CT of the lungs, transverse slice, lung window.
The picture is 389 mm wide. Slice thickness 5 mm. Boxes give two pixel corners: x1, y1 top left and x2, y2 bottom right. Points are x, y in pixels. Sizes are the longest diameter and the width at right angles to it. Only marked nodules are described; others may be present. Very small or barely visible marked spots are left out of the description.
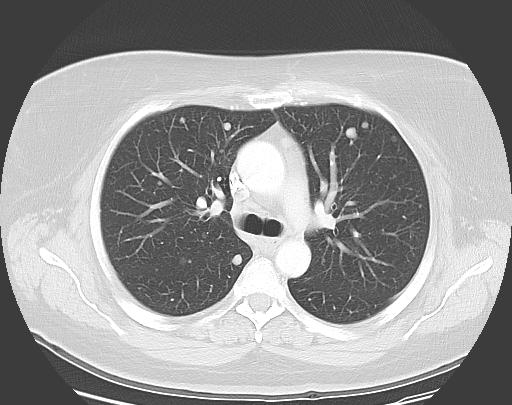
At least eight nodules are seen on this slice. (1) Nodule, 0.5 x 0.4 cm, in the right lung, surrounded by aerated lung, at (160, 183). (2) Nodule, 0.4 x 0.3 cm, in the right lung, posterior, at (189, 261). (3) Nodule, 0.5 x 0.4 cm, in the right lung, anterior, away from the chest wall, at (220, 151). (4) 0.7 x 0.6 cm nodule in the right lung, anterior, peripheral, within x1=221 y1=122 x2=230 y2=130. (5) 0.9 x 0.7 cm nodule in the right lung, posteriorly, within x1=232 y1=255 x2=241 y2=265. (6) 1.0 x 0.9 cm nodule in the left lung, anterior, within x1=345 y1=127 x2=357 y2=138. (7) Nodule, 0.6 x 0.6 cm, in the left upper zone, anterior, close to the pleura, within x1=361 y1=122 x2=368 y2=129. (8) Nodule, 0.4 x 0.3 cm, in the left lung, anteriorly, at (392, 137).